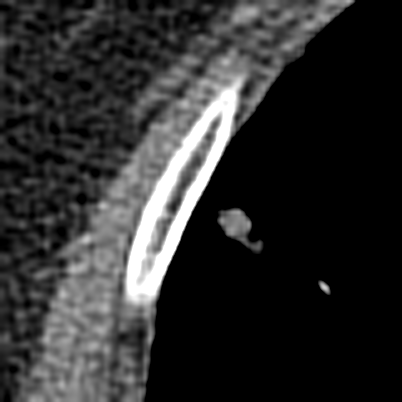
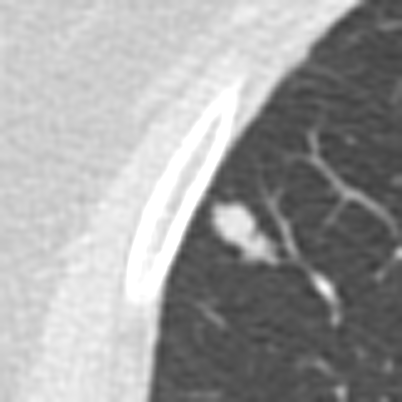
CT of the chest, enlarged transverse slice, mediastinal window, then lung window.
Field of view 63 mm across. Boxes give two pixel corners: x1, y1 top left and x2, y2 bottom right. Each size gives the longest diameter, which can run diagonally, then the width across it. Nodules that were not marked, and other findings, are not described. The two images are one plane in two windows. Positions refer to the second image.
{"findings": "A nodule is seen in the lung, subpleural; it measures about 6 mm on this slice.", "position": "It lies within x1=218 y1=208 x2=265 y2=257.", "impression": "Nodule in the lung, 5 mm in average diameter."}